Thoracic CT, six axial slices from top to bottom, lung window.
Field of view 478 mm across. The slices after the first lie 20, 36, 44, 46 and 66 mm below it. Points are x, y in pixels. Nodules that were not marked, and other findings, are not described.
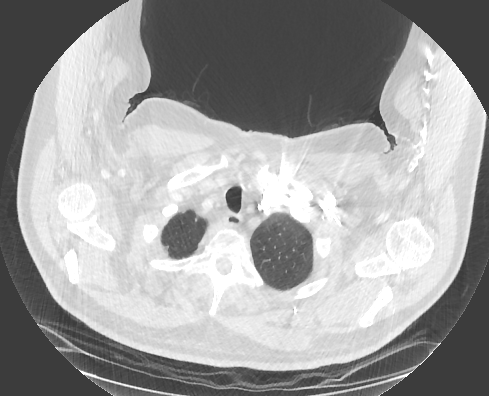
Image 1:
No nodule is recorded at this level.
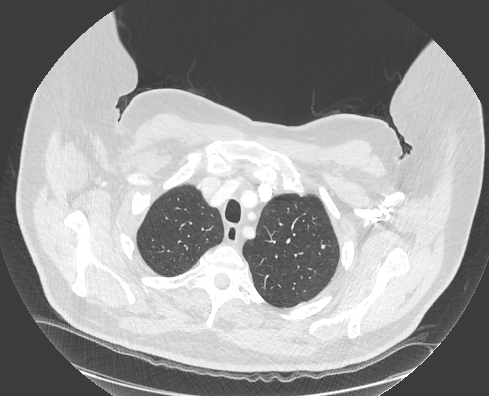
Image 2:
There is a nodule in the left upper lobe, measuring about 0.6 x 0.5 cm. Position: (323, 247).
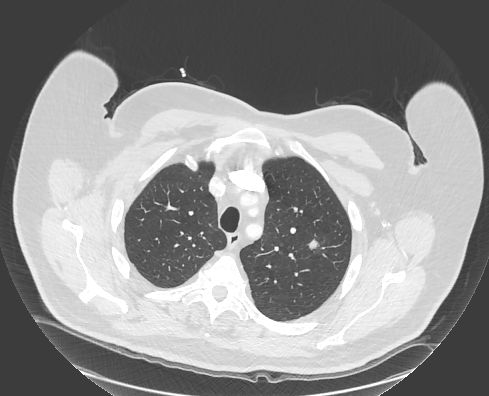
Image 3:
A solid nodule is seen in the left upper lobe; it measures about 0.8 x 0.7 cm on this slice. It lies at (313, 244).
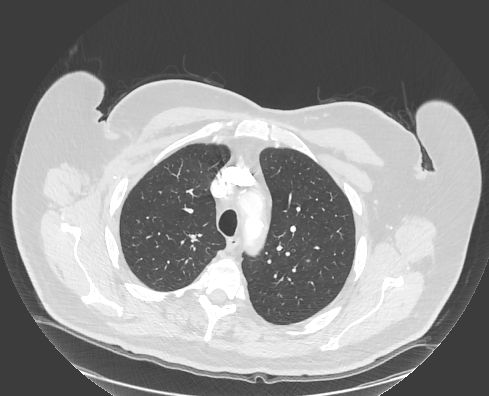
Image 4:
There is a solid nodule in the left upper lobe, measuring about 0.5 x 0.3 cm. It is larger on the slices below. Position: (308, 260).
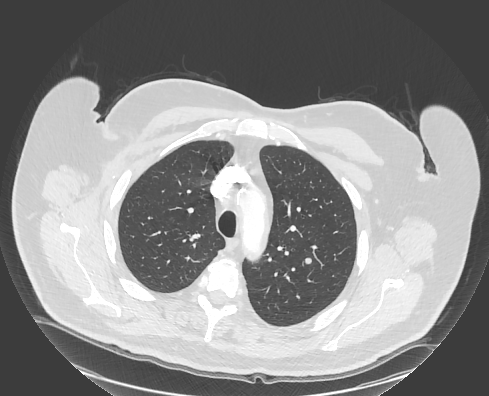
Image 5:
This slice shows a solid nodule of about 0.6 x 0.6 cm in the left upper lobe. Position: (308, 260).
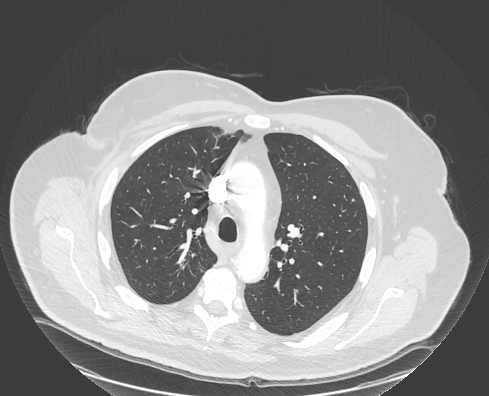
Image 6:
Nodule in the left upper lobe, close to the pleura, about 0.4 x 0.3 cm. It lies about 6 mm from the chest wall pleura. It lies at (353, 200).
Summary: These slices show four nodules in the left lung.